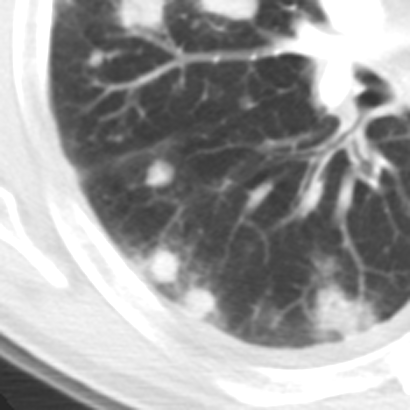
Chest CT, enlarged axial slice, lung window settings.
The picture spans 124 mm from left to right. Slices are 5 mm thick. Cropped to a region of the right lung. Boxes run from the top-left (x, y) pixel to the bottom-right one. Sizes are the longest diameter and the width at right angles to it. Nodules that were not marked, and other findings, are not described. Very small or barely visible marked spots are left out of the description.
At least three nodules are seen on this slice. (1) 9 mm pulmonary nodule in the right lung, away from the chest wall, within (147, 163) to (171, 185). (2) 12 by 11 mm solid pulmonary nodule in the right lung, within (149, 247) to (183, 283). (3) Pulmonary nodule, 17 by 12 mm, in the right lung, within (317, 289) to (369, 330).